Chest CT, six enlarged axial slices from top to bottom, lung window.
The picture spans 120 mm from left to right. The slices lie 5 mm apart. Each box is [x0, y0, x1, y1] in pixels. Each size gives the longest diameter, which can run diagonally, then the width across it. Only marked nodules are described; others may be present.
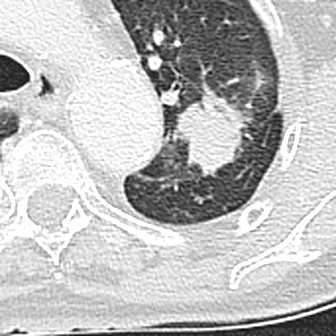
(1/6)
A solid mass is seen in the lung; it measures about 28 by 24 mm on this slice. It lies within [177, 100, 243, 176].
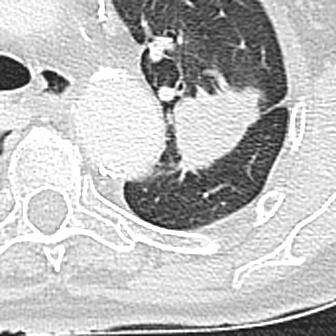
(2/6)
At this level it is about 39 by 26 mm. It is dense throughout, with no ground-glass part. Its bounding box is [175, 88, 260, 172].
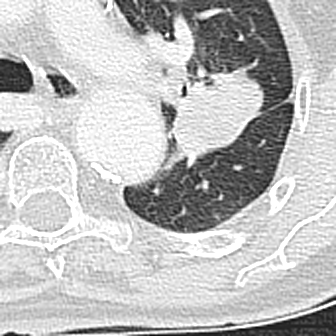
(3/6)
It measures about 37 by 24 mm on this slice. Position: [175, 72, 264, 156].
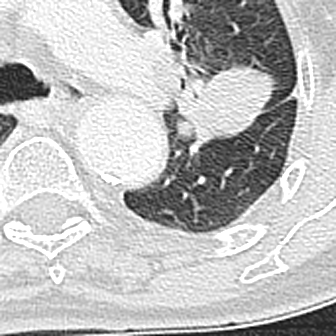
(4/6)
At this level it is about 33 by 22 mm. It lies within [191, 69, 274, 140].
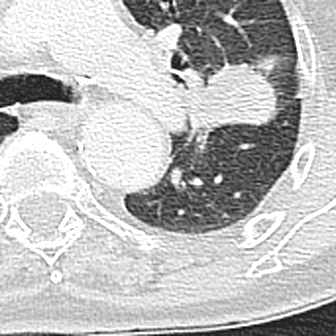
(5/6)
The mass measures about 30 by 24 mm here. Location on the image: [196, 65, 276, 131].
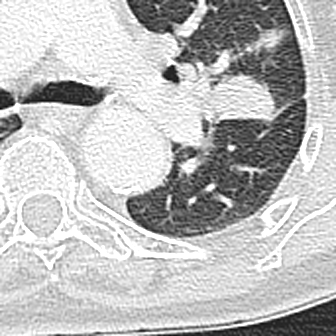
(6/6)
About 26 by 18 mm here. Position: [204, 75, 274, 121].
Conclusion: Solid mass in the lung, up to 39 mm on these images. A lung mass over 3 cm is treated as cancer until proven otherwise and usually needs PET/CT and tissue sampling.